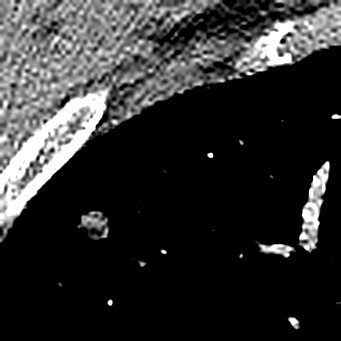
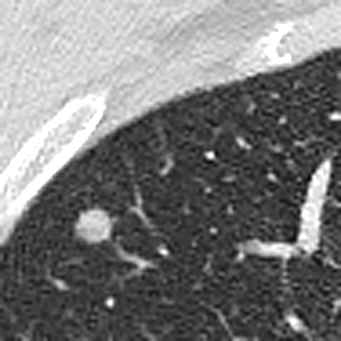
CT of the lungs, several views of one nodule.
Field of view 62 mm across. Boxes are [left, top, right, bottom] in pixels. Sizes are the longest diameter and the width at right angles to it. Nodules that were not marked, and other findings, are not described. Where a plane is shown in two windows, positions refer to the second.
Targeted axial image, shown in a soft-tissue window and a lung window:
A solid nodule is seen in the lung, peripheral; it measures about 7 mm on this slice. It is dense throughout, with no ground-glass part. It lies about 8 mm from the chest wall pleura. Its bounding box is [76, 210, 111, 246].
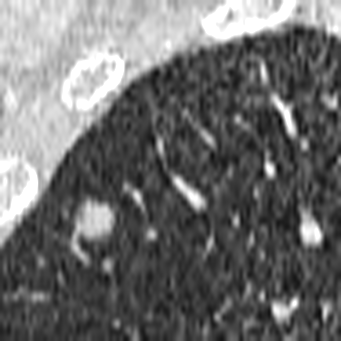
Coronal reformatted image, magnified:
Rounded solid nodule in the lung, about 8 mm. Its bounding box is [78, 198, 113, 238].
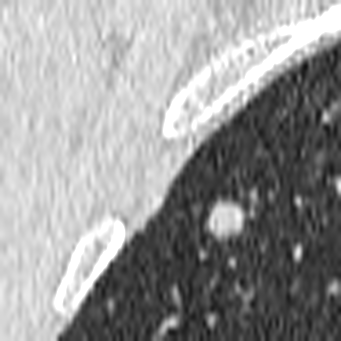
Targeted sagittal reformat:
Solid nodule in the lung, about 9 x 7 mm. Position: [210, 198, 246, 238].
Impression: Solid nodule in the lung. It has a volume of about 220 mm³ and a craniocaudal extent of 8 mm.